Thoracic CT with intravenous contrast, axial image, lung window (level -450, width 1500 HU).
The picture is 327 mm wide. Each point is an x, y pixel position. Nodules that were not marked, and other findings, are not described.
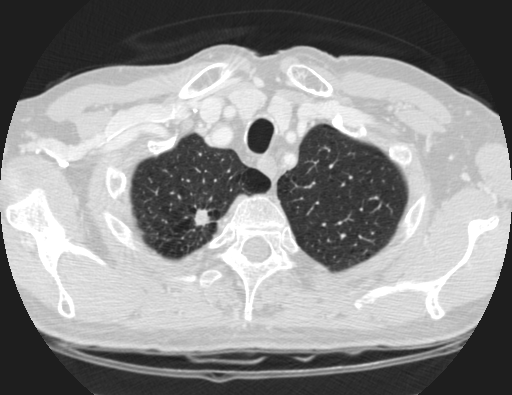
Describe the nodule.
This slice shows a solid nodule of about 12 x 11 mm in the right apical lung, posteriorly.
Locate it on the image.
Position: (202, 218).